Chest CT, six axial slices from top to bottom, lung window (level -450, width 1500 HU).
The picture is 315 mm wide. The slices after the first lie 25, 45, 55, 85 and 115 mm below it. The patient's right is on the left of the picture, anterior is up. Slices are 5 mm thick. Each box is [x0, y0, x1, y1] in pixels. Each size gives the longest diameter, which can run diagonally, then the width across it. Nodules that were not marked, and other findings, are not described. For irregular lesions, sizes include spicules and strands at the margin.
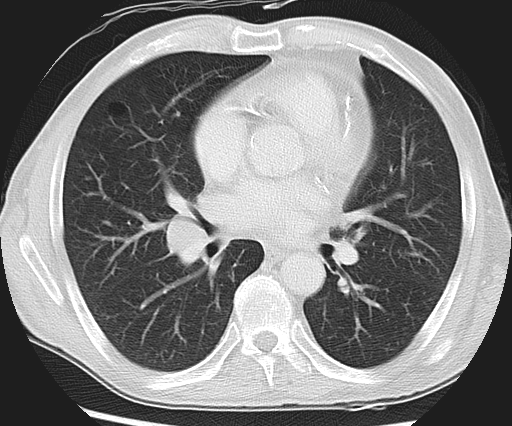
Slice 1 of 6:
No nodule is marked on this slice.
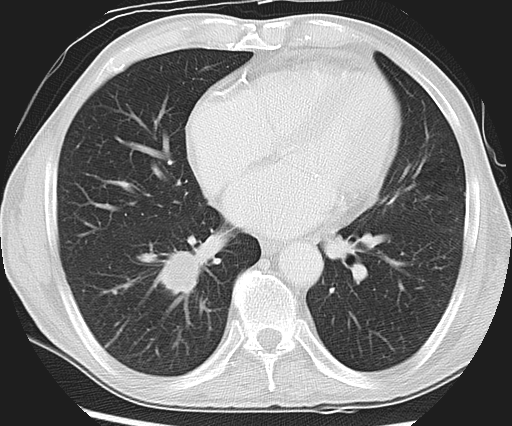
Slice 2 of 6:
There is a lesion in the right lower lobe, posteriorly, measuring about 2.7 x 2.4 cm. Position: [160, 250, 199, 293].
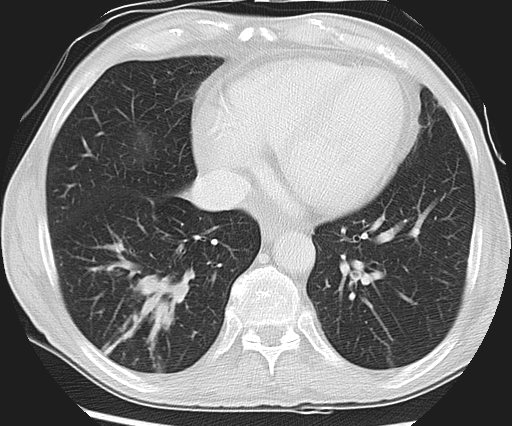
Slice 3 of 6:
At this level it is about 5.4 x 3.3 cm. Position: [135, 268, 195, 342].
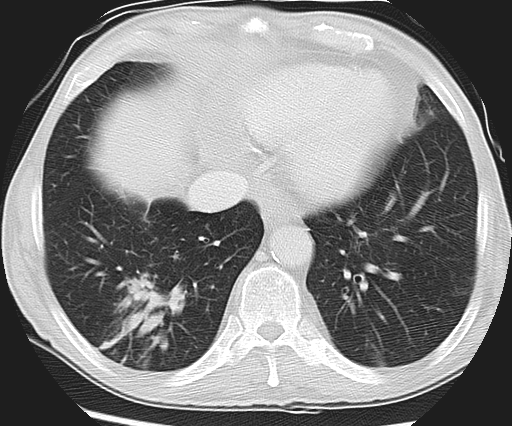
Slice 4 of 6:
The lesion measures about 4.8 x 3.6 cm here. Position: [113, 276, 187, 336].
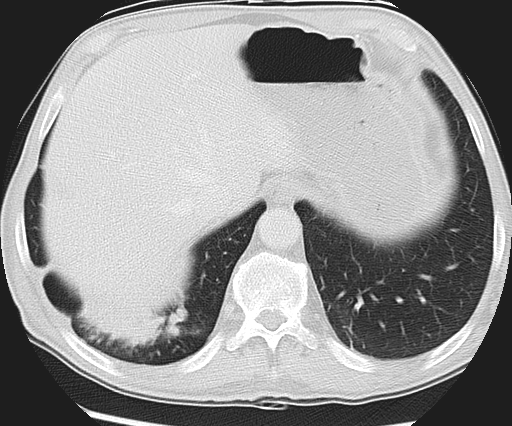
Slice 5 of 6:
The lesion measures about 2.3 x 1.3 cm here. Position: [164, 305, 189, 337].
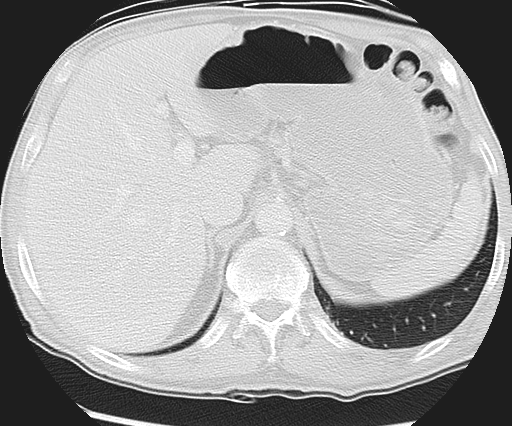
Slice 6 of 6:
No nodule is recorded at this level.
Conclusion: Lesion in the right lower lobe, up to 5.4 cm on these images.